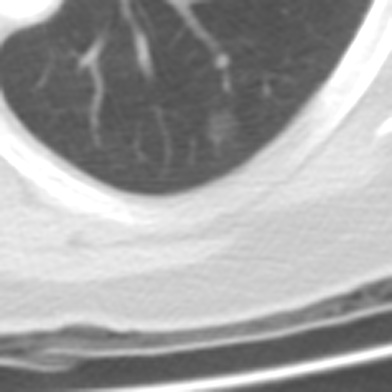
CT of the chest, magnified axial slice, lung window.
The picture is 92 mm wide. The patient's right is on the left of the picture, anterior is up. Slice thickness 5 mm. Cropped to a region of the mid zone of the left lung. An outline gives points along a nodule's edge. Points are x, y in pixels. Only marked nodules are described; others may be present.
Findings: Two nodules are seen on this slice. (1) 8 mm solid nodule in the left mid zone, outline 229,110 208,119 208,130 223,144 236,136 236,120. (2) Nodule, 4 mm, in the left lung, away from the chest wall, outline 219,56 218,70 232,71 233,58.
IMPRESSION: Multiple pulmonary nodules, up to 8 mm here.